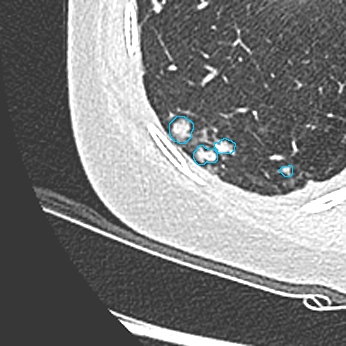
CT of the chest, transverse slice, magnified, lung window (level -600, width 1500 HU).
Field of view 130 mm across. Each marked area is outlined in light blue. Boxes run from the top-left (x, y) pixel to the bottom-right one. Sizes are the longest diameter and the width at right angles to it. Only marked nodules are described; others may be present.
Findings: This slice shows four pulmonary nodules. (1) 9 mm solid nodule, within (171, 118) to (191, 141). (2) Solid nodule, 8 by 6 mm, within (195, 147) to (215, 162). (3) Solid nodule, 7 by 5 mm, within (216, 140) to (233, 151). (4) 4 mm nodule, close to the pleura, within (281, 167) to (290, 174).
Summary: Four pulmonary nodules, the largest 9 mm on this slice.